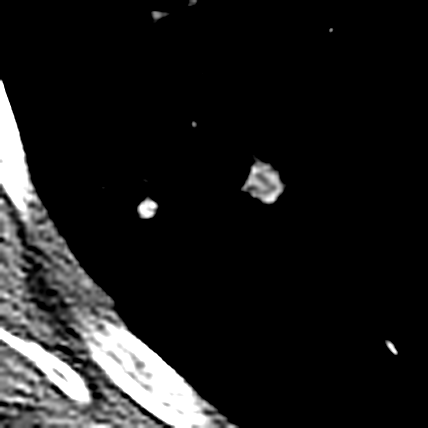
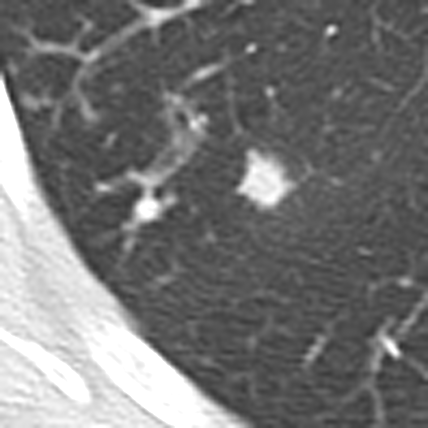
CT of the chest, enlarged axial slice, mediastinal window, then lung window.
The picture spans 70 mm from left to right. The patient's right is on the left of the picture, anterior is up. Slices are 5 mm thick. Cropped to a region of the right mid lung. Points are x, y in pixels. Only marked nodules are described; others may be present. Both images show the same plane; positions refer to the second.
- Findings: Two nodules are seen on this slice. (1) Nodule, 5 mm, in the right lung, at (146, 211). (2) 10 by 9 mm solid nodule in the right mid lung, surrounded by aerated lung, at (265, 184).
- Impression: Multiple pulmonary nodules, up to 10 mm here.